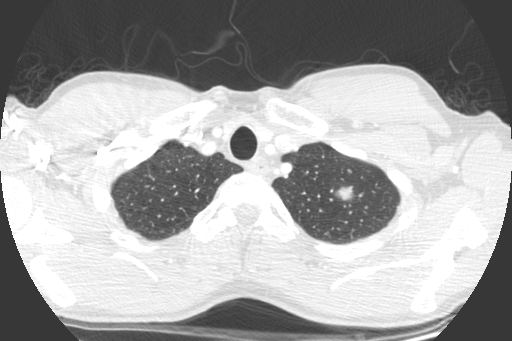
CT of the lungs, series of seven axial images, cranial to caudal, lung window settings.
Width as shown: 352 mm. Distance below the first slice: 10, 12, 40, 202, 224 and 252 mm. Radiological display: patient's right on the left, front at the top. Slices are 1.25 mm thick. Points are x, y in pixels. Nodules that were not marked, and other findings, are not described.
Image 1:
A solid nodule is seen in the left upper lobe; it measures about 14 by 10 mm on this slice. This slice passes near its upper edge. Position: (345, 194).
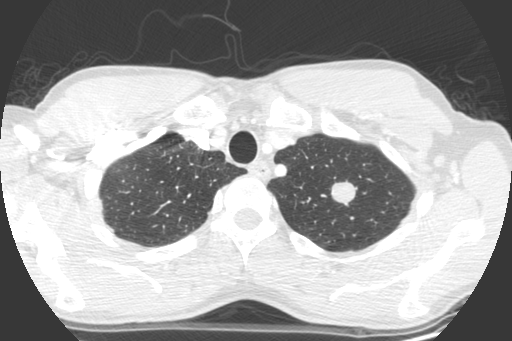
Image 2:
Rounded solid nodule in the left upper lobe, away from the chest wall, about 18 by 15 mm. It is of uniform soft-tissue density and hides the vessels within it. Location on the image: (344, 193).
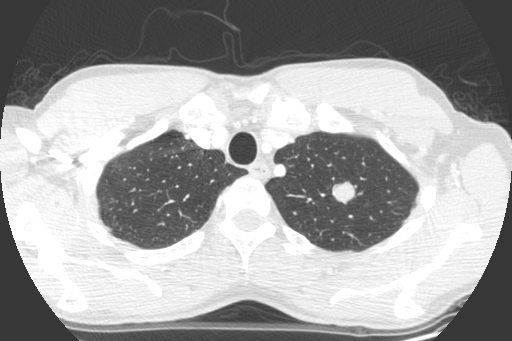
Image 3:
There is a solid nodule in the left upper lobe, surrounded by aerated lung, measuring about 16 by 16 mm. Position: (343, 193).
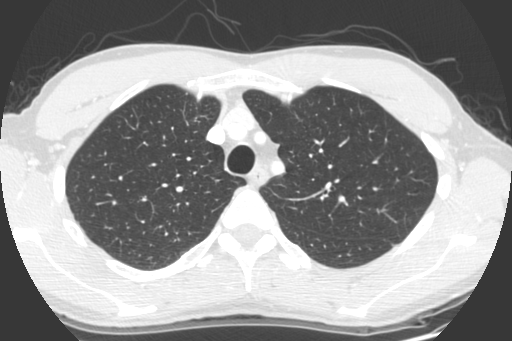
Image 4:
No marked nodule on this slice.
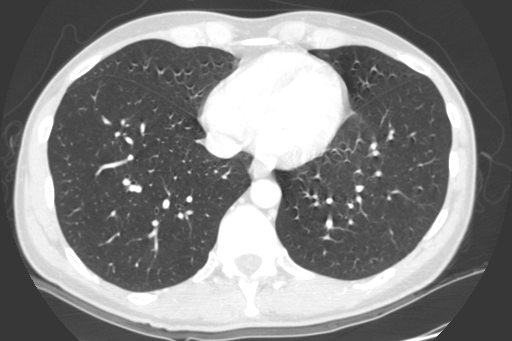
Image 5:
No nodule is marked on this slice.
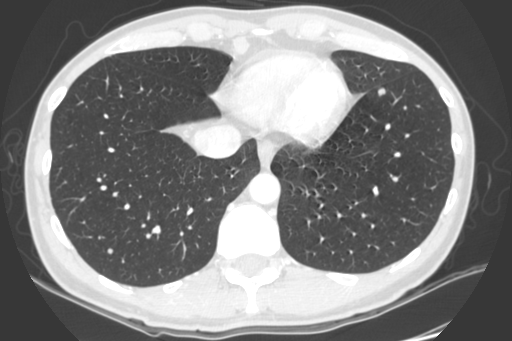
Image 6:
Nodule in the lower zone of the left lung, anterior, away from the chest wall, about 6 mm. Location on the image: (382, 91).
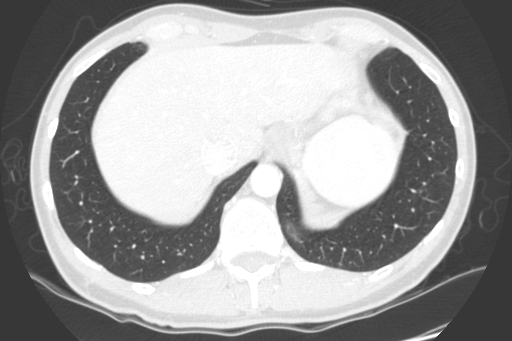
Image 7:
No nodule is recorded at this level.
Conclusion: These slices show two nodules in the left lung.